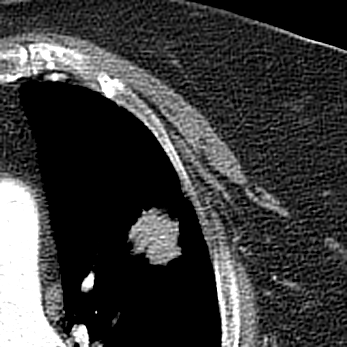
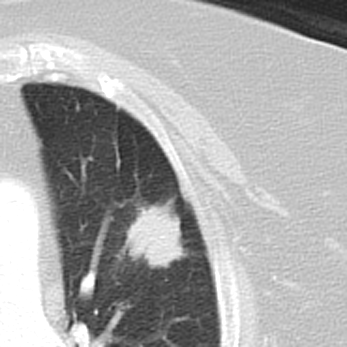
Thoracic CT, targeted transverse slice, mediastinal window, then lung window.
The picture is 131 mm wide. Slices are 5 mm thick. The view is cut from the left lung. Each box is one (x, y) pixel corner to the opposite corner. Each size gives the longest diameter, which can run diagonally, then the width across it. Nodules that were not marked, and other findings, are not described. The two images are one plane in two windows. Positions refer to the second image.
A solid nodule is seen in the left lung, peripheral; it measures about 25 by 20 mm on this slice. Its bounding box is (129, 206) to (181, 271).